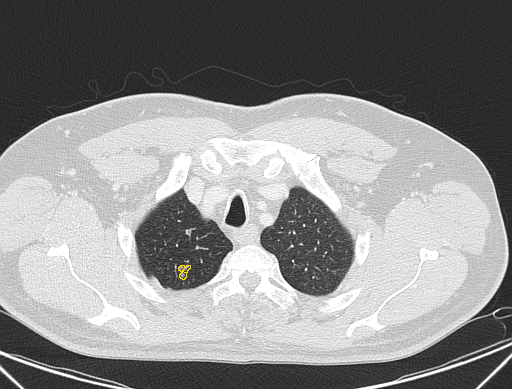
CT of the chest, axial image, lung window (level -500, width 1500 HU).
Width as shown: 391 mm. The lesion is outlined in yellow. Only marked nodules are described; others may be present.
- Findings: An irregular nodule or cluster of touching nodules is seen in the right upper lobe, posterior, subpleural; it measures about 5 mm on this slice.